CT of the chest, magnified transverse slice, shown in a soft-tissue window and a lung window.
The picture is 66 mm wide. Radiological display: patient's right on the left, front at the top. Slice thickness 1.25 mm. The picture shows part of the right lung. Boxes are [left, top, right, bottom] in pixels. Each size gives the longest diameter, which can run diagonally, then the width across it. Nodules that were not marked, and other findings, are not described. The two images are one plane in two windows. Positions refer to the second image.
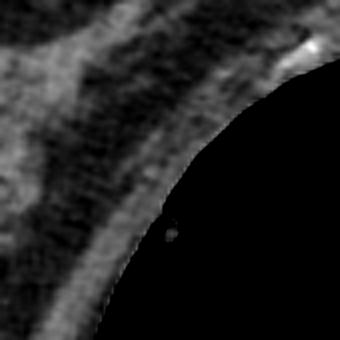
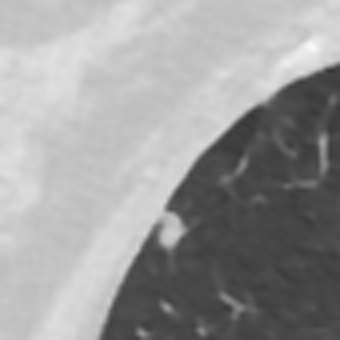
FINDINGS: This slice shows a solid nodule of about 0.7 x 0.4 cm in the right lung, in contact with the chest wall pleura. Its bounding box is [164, 212, 187, 247].
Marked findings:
Right lung: solid nodule, 0.7 cm.